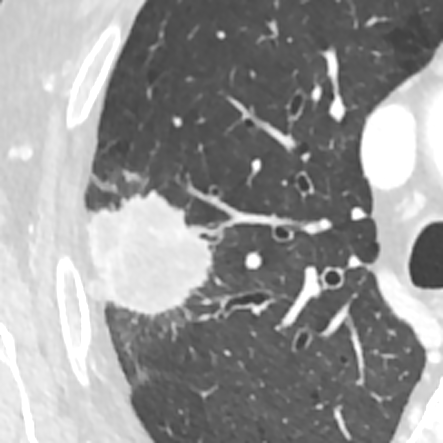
Thoracic CT, targeted axial slice, lung window settings.
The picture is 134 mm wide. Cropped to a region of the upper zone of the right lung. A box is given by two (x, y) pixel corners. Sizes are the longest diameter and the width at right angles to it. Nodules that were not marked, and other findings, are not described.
Solid lung mass in the right upper lung, abutting the pleura, about 41 x 38 mm. Position: (89, 187)-(215, 315).